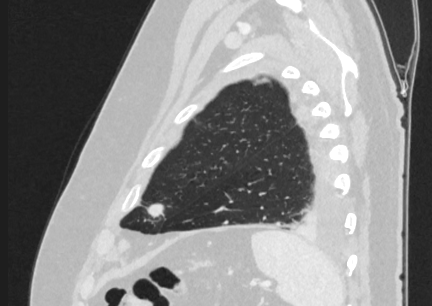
CT of the chest, contrast-enhanced, sagittal reformatted image, lung window.
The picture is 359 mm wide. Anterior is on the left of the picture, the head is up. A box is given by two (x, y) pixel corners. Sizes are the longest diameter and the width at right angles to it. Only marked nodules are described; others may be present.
On this image: A solid nodule is seen in the lower lung, anteriorly; it measures about 1.4 x 1.2 cm on this plane. It is of uniform soft-tissue density and hides the vessels within it. Position: (148, 202)-(164, 216).